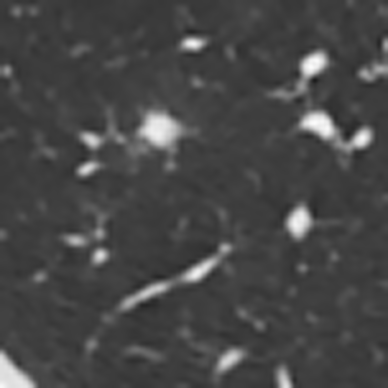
Chest CT, enlarged axial image, lung window (level -550, width 1400 HU).
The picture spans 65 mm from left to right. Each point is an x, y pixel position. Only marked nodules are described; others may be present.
Solid nodule in the lung, surrounded by aerated lung, about 7 mm. Location on the image: (162, 132).